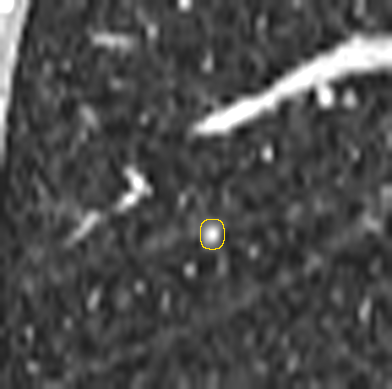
CT of the chest, targeted coronal reformatted image, lung window.
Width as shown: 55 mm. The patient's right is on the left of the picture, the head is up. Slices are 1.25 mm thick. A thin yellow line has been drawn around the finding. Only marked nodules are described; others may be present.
FINDINGS: There is a nodule in the lung, measuring about 0.4 x 0.4 cm.
Conclusion: Nodule in the lung, mean diameter 0.4 cm.